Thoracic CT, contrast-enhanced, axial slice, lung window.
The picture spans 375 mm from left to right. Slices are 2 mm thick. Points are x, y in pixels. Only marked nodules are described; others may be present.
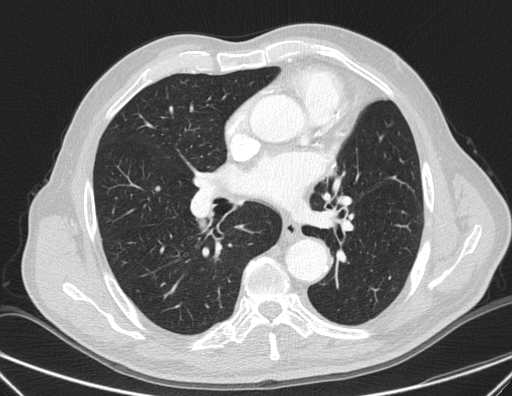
{"findings": "There is a lung nodule in the right mid lung, away from the chest wall, measuring about 6 x 4 mm.", "position": "(158, 188).", "impression": "6 mm lung nodule in the right mid zone."}